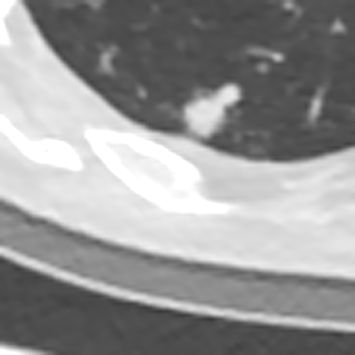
Chest CT, four enlarged axial slices from top to bottom, lung window settings.
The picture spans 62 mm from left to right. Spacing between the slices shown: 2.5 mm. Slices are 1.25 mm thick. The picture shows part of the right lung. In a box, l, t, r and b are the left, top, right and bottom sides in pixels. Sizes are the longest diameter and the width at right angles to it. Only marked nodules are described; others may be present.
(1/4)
This slice shows a solid lung nodule of about 7 mm in the right lung. This slice passes near its upper edge. Location on the image: l=189, t=100, r=223, b=138.
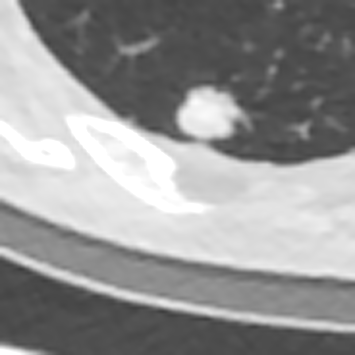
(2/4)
There is a solid lung nodule in the right lung, in contact with the chest wall pleura, measuring about 11 x 10 mm. It is of uniform soft-tissue density and hides the vessels within it. Position: l=179, t=89, r=242, b=138.
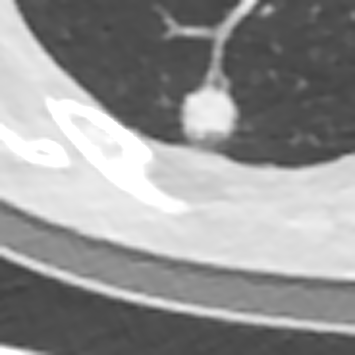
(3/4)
Solid lung nodule in the right lung, against the costal pleura, about 10 x 10 mm. Location on the image: l=185, t=89, r=238, b=138.
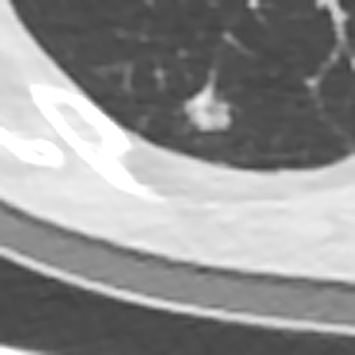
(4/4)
A solid lung nodule is seen in the right lung; it measures about 9 mm on this slice. It lies within l=189, t=87, r=234, b=134.
Conclusion: Solid lung nodule in the right lung. It is 11 x 10 mm at its widest and spans 10 mm craniocaudally.